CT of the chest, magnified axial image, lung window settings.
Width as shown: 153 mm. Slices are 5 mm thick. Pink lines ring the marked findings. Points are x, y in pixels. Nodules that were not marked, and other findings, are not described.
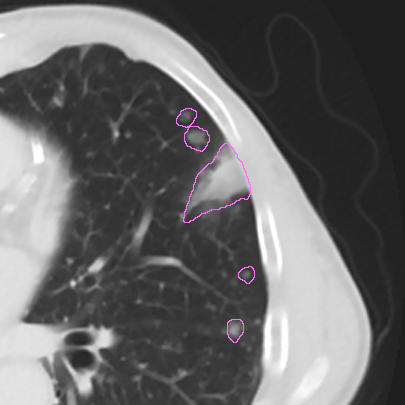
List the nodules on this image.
There are five pulmonary lesions on this slice. (1) Nodule, 7 x 5 mm, peripheral, at (187, 116). (2) Nodule, 9 mm, close to the pleura, at (196, 138). (3) 33 x 20 mm mass, at (224, 181). (4) Nodule, 7 x 5 mm, subpleural, at (235, 327). (5) 5 mm nodule, subpleural, at (247, 274).